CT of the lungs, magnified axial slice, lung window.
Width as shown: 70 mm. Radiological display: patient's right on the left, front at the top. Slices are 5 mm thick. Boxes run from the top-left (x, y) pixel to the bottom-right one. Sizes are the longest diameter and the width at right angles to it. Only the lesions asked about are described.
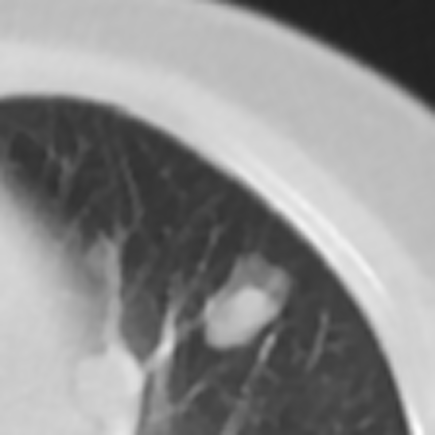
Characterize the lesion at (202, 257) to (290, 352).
Solid nodule in the lung, close to the pleura, about 16 by 11 mm.